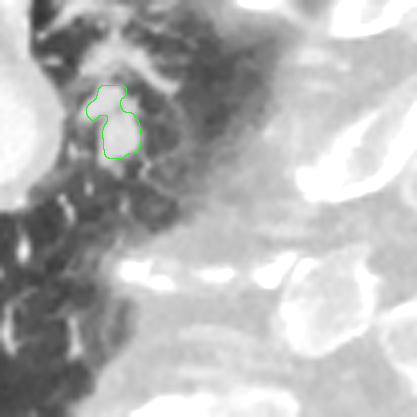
Chest CT, enlarged sagittal reconstruction, lung window.
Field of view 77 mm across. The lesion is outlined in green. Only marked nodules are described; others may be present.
Description: Irregular solid nodule in the lung, about 13 by 8 mm. It is of uniform soft-tissue density and hides the vessels within it.
Summary: Solid nodule in the lung, 13 mm.